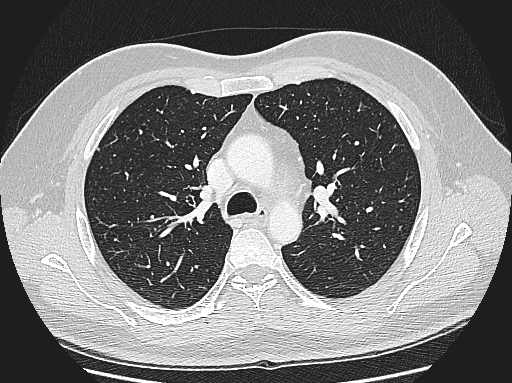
Chest CT, four axial slices from top to bottom, lung window (level -450, width 1500 HU).
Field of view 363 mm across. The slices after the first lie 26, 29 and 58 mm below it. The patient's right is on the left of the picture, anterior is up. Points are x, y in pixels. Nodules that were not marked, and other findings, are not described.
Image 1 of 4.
No marked nodule on this slice.
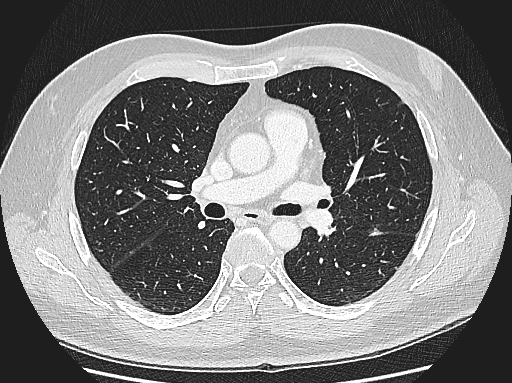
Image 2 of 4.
This slice shows a solid nodule of about 10 by 5 mm in the left mid zone. It lies at (376, 232).
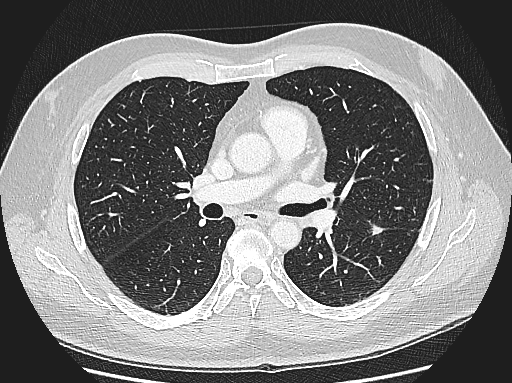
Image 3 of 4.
At this level it is about 8 mm. It is largest on this slice. It lies at (377, 230).
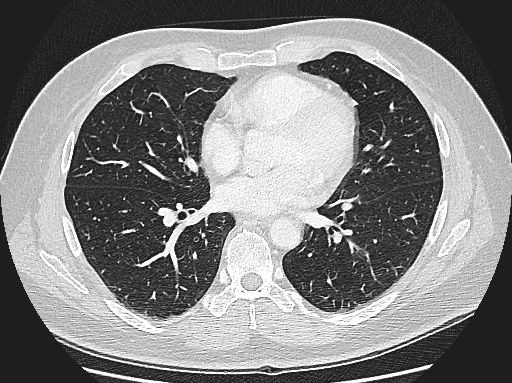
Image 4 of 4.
No nodule is recorded at this level.
Conclusion: Solid nodule in the left mid lung. It has a volume of about 210 mm³ and a craniocaudal extent of 8 mm.